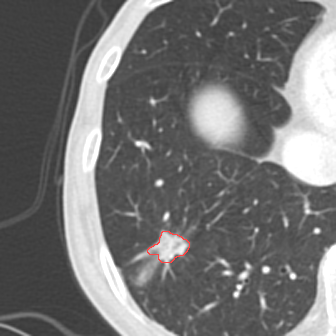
CT of the lungs, targeted transverse slice, lung window settings.
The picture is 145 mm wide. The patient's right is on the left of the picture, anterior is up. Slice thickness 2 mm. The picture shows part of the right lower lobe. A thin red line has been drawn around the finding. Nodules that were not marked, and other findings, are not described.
Findings: There is a solid nodule in the right lower lobe, measuring about 17 x 12 mm.
IMPRESSION: Right lower lobe: solid nodule, 17 mm.